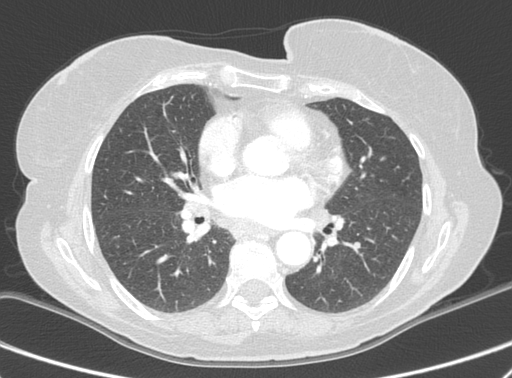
CT of the lungs with intravenous contrast, transverse slice, lung window (level -600, width 1600 HU).
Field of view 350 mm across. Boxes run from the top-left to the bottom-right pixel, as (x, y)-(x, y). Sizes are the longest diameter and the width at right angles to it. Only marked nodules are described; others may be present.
There is a pulmonary nodule in the left mid zone, away from the chest wall, measuring about 6 mm. Location on the image: (354, 242)-(360, 249).